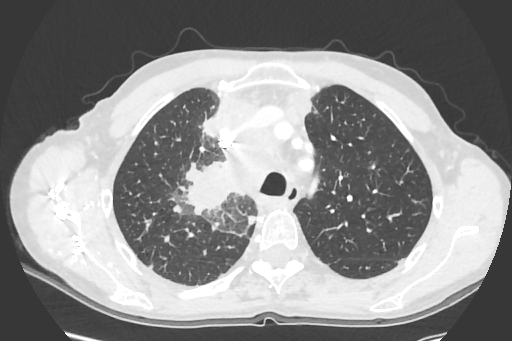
CT of the lungs, contrast-enhanced, seven axial slices from top to bottom, lung window settings.
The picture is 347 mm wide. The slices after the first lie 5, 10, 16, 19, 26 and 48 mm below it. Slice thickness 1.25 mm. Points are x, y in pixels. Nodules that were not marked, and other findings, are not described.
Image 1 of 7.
This slice shows a solid nodule of about 6 mm in the right upper lobe. It lies at (177, 209).
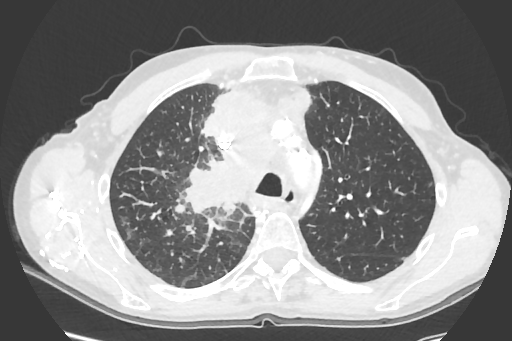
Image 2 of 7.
Solid nodule in the right upper lobe, about 6 mm. It is dense throughout, with no ground-glass part. Location on the image: (180, 209).
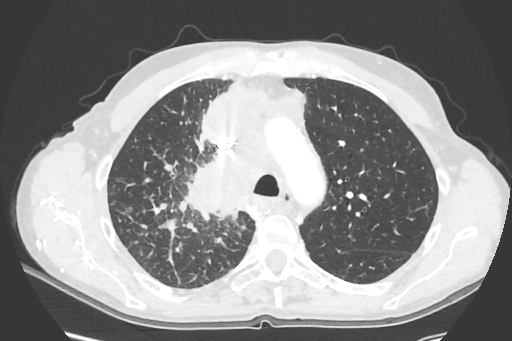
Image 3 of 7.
Solid nodule in the right upper lobe, about 6 mm. It lies at (183, 206).
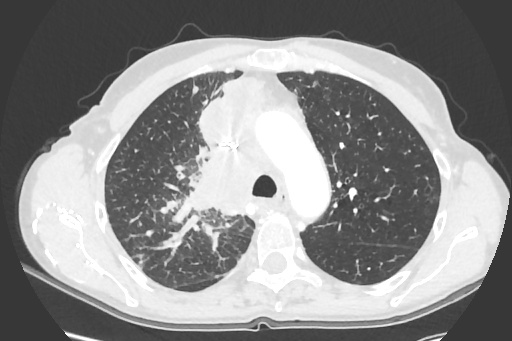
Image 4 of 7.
A nodule is seen in the upper zone of the right lung, anteriorly, subpleural; it measures about 6 x 4 mm on this slice. Location on the image: (196, 89).
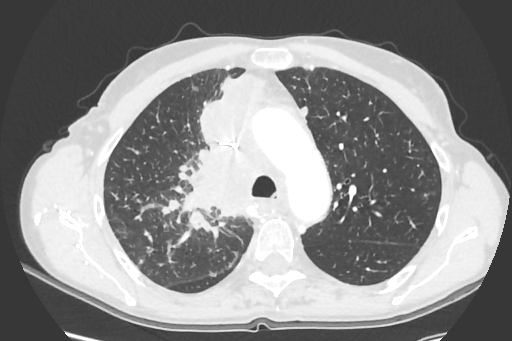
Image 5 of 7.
This slice shows a nodule of about 6 mm in the upper zone of the left lung, anteriorly, against the mediastinum or hilum. It lies at (304, 111).
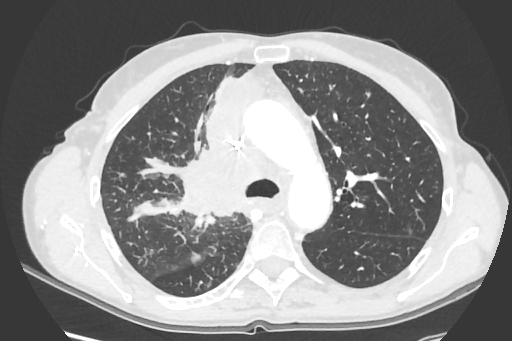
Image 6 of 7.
A solid nodule is seen in the upper zone of the right lung, posteriorly, surrounded by aerated lung; it measures about 8 x 6 mm on this slice. Position: (196, 257).
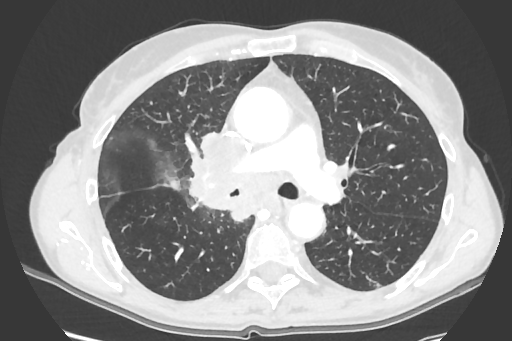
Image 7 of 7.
This slice shows a rounded nodule of about 9 mm in the right mid lung. Position: (176, 185).
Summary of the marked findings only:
These slices show multiple nodules in both lungs.